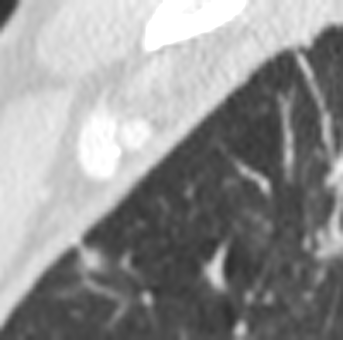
Thoracic CT, magnified sagittal reformatted image, lung window settings.
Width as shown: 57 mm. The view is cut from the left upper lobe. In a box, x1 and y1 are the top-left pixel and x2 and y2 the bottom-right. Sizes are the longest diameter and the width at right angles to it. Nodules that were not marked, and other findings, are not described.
Description: Nodule in the left upper lobe, about 0.3 x 0.3 cm. Location on the image: x1=84 y1=251 x2=99 y2=267.